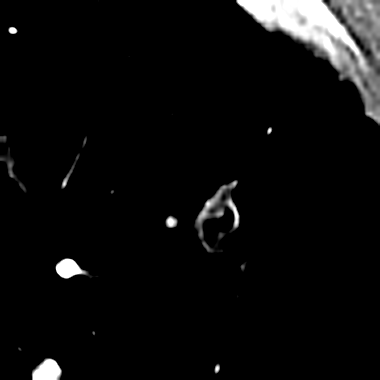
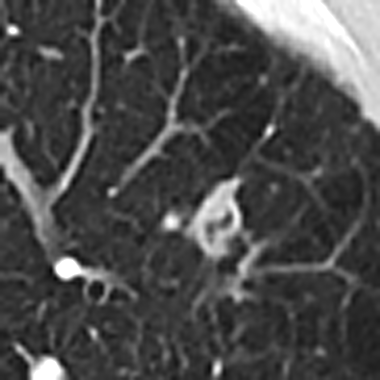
Chest CT, magnified axial image, shown in a soft-tissue window and a lung window.
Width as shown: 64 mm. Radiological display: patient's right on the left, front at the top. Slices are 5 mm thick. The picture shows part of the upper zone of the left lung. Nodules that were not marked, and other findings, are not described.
On this image: There is a lesion in the left upper zone, surrounded by aerated lung, measuring about 1.4 x 0.8 cm.
Conclusion: Lesion in the left upper zone, 1.4 cm.